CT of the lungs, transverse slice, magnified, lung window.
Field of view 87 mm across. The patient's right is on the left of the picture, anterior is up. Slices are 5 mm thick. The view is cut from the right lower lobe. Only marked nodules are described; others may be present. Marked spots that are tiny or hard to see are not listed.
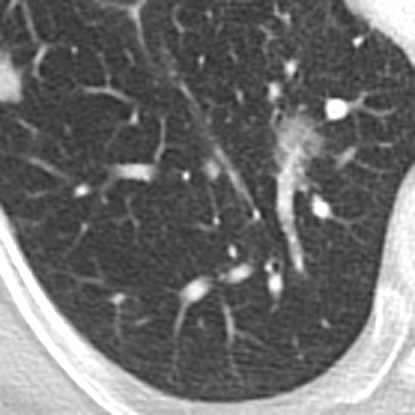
- Findings: This slice shows a solid pulmonary nodule of about 11 by 10 mm in the right lower lobe.